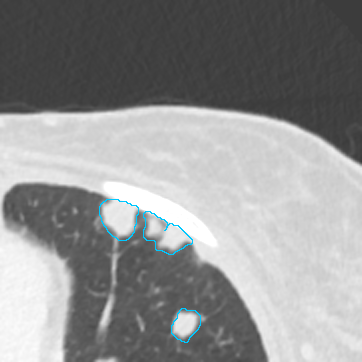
CT of the lungs, axial image, magnified, lung window.
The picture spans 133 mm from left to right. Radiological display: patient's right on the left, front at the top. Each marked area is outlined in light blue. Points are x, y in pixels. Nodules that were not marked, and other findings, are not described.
FINDINGS: This slice shows three pulmonary nodules. (1) Solid nodule, 15 by 13 mm, against the costal pleura, at (119, 217). (2) 20 by 11 mm solid nodule, against the costal pleura, at (173, 239). (3) Nodule, 11 by 10 mm, at (188, 322).
Conclusion: Multiple pulmonary nodules, up to 20 mm here.